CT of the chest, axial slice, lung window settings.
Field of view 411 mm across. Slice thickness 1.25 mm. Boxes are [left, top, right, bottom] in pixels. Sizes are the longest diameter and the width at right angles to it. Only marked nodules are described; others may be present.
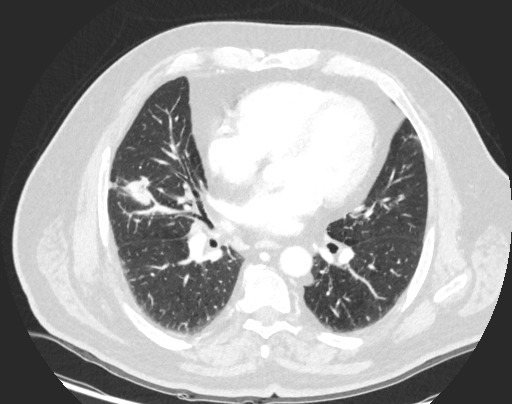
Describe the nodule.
Solid mass in the right lung, about 2.1 x 1.2 cm.
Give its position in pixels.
Position: [128, 181, 148, 204].